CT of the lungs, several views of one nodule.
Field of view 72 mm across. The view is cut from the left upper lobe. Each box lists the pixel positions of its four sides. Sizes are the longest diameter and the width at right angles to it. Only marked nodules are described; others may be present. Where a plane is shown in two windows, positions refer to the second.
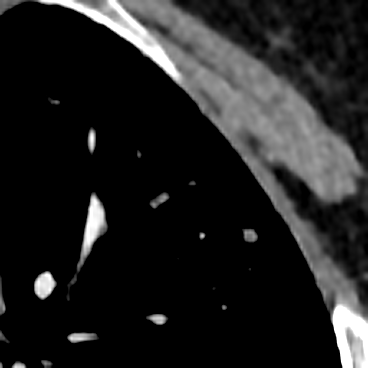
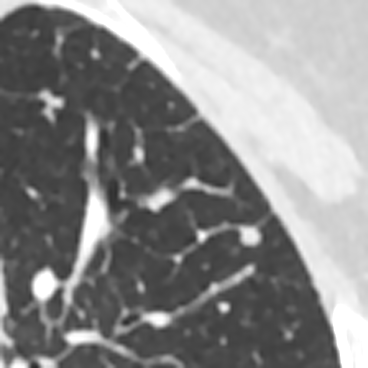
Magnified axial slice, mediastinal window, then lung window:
Nodule in the left upper lobe, peripheral, about 4 mm. Distance to the pleura is about 4 mm. Location on the image: left=241, top=227, right=262, bottom=249.
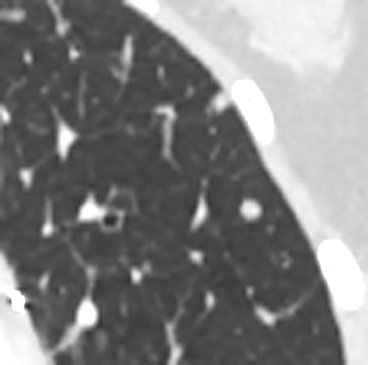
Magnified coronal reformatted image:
Two nodules are seen on this plane. (1) Nodule, 4 mm, in the left lung, within left=210, top=93, right=229, bottom=112. (2) Nodule, 5 mm, in the left upper lobe, within left=243, top=200, right=261, bottom=220.
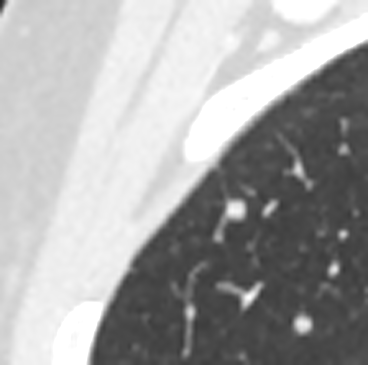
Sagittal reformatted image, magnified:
Nodule in the left upper lobe, about 4 mm. It lies within left=227, top=200, right=248, bottom=220.
Conclusion: These slices show multiple nodules in the left lung.